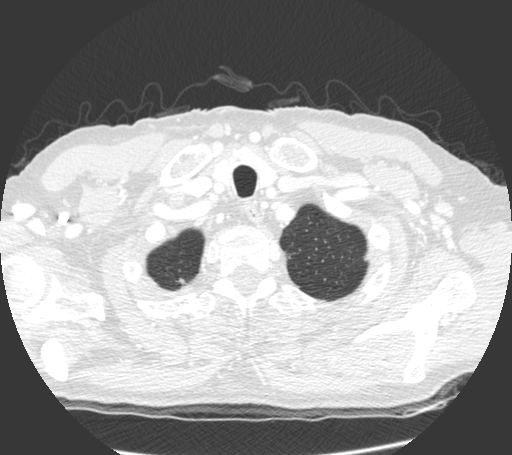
Chest CT with intravenous contrast, series of four axial images, cranial to caudal, lung window (level -600, width 1500 HU).
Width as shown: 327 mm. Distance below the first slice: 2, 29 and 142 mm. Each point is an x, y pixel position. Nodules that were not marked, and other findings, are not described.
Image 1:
This slice shows a nodule of about 4 mm in the right apical zone, posterior. Position: (182, 281).
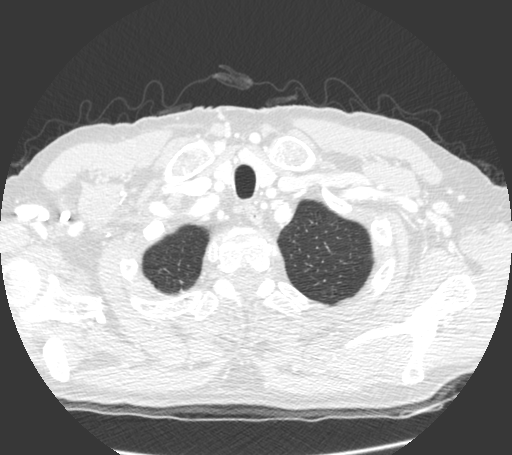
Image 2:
Nodule in the right apical zone, posterior, about 3 mm. It lies at (181, 282).
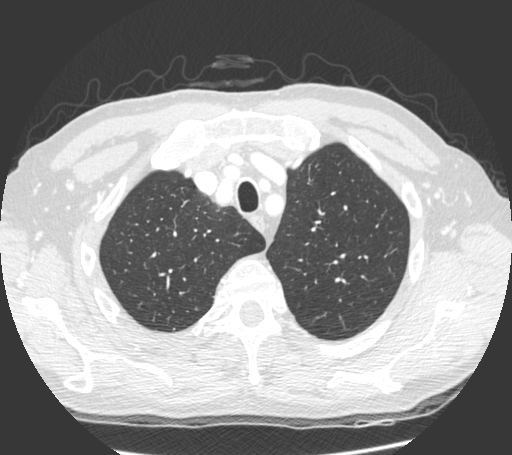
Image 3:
No marked nodule on this slice.
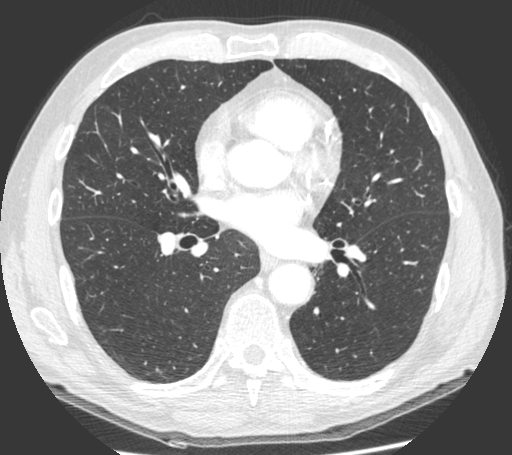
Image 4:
No marked nodule on this slice.
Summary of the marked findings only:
Nodule in the right apical zone. It has a volume of about 19 mm³ and a craniocaudal extent of 3 mm.